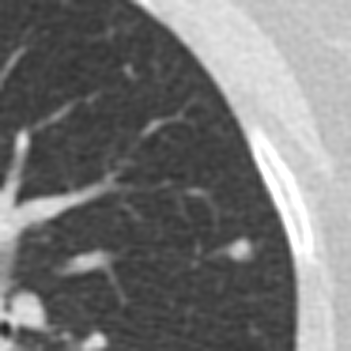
CT of the chest, enlarged axial slice, lung window settings.
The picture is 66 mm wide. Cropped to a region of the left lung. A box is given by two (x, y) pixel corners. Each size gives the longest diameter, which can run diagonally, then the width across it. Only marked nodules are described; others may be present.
This slice shows a pulmonary nodule of about 0.5 x 0.3 cm in the left lung. It lies within (230, 242)-(252, 259).